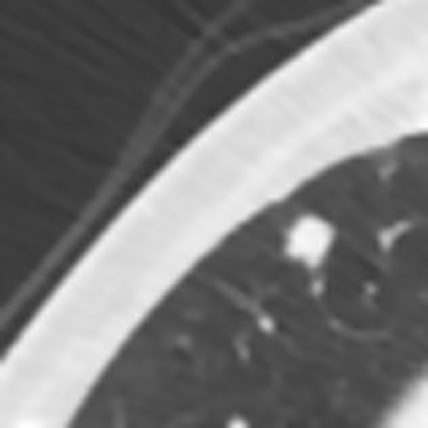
CT of the lungs, enlarged transverse slice, lung window settings.
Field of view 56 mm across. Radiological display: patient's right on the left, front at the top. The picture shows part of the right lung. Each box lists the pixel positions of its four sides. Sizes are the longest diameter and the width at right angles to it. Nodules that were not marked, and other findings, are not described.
FINDINGS: Solid nodule in the right lung, subpleural, about 6 mm. It is dense throughout, with no ground-glass part. It lies within left=289, top=222, right=335, bottom=270.
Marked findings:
6 mm solid nodule in the right lung.